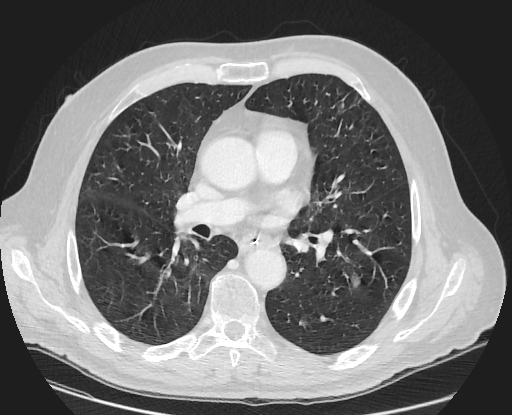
Thoracic CT, series of three axial images, cranial to caudal, lung window (level -450, width 1500 HU).
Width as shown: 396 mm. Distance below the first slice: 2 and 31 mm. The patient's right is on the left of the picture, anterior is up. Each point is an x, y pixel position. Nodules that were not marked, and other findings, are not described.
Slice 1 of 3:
This slice shows a solid nodule of about 13 by 8 mm in the left lung, posteriorly. Position: (356, 280).
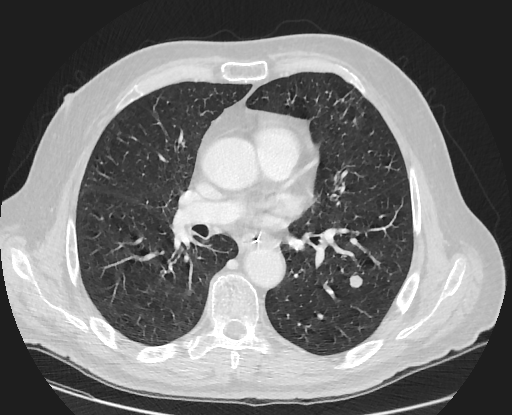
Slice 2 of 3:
It measures about 12 by 11 mm on this slice. Location on the image: (356, 282).
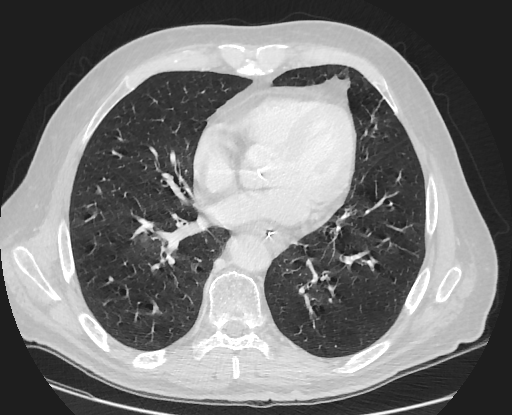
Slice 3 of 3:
No marked nodule on this slice.
Summary: Solid nodule in the left lung. It measures 12 by 11 mm on its widest slice and 10 mm from top to bottom, volume about 830 mm³.